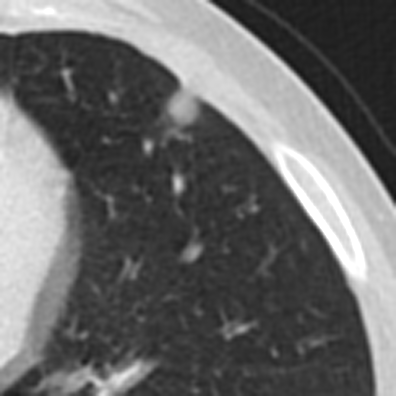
Chest CT, five enlarged axial slices from top to bottom, lung window (level -450, width 1500 HU).
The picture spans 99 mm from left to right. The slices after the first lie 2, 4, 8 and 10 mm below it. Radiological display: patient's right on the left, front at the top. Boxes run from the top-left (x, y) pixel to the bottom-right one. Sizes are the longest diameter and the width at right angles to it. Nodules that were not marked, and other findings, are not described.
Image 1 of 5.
Solid nodule in the lung, about 1.0 x 0.8 cm. Location on the image: (169, 91) to (200, 129).
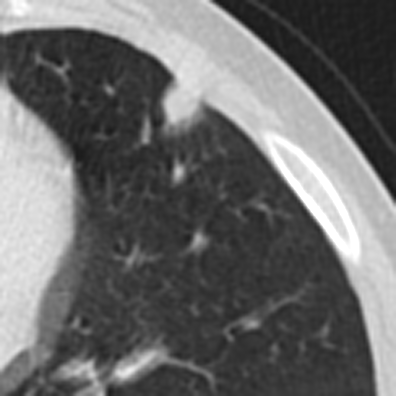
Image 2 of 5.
This slice shows a solid nodule of about 1.2 x 1.0 cm in the lung. It lies within (166, 84) to (203, 129).
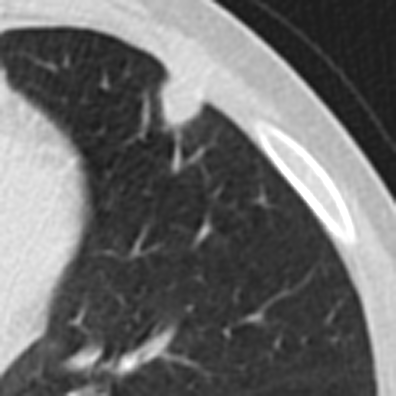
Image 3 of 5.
This slice shows a round solid nodule of about 1.2 x 1.1 cm in the lung, against the costal pleura. Its bounding box is (162, 81) to (205, 126).
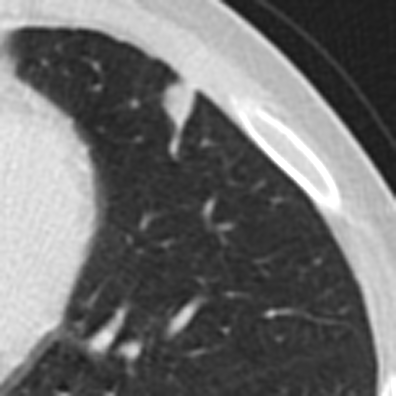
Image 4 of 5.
Solid nodule in the lung, about 1.8 x 0.8 cm. Position: (166, 84) to (194, 153).
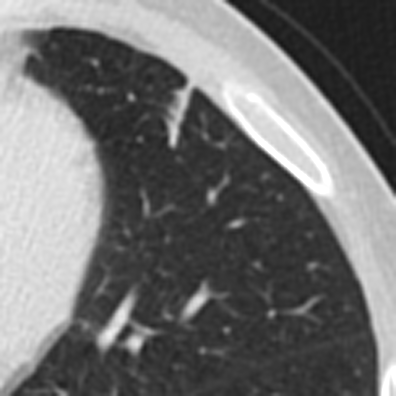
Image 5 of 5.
This slice shows a solid nodule of about 1.5 x 0.4 cm in the lung. It is larger on the slices above. It lies within (169, 91) to (191, 147).
IMPRESSION: Solid nodule in the lung, up to 1.8 cm on these images.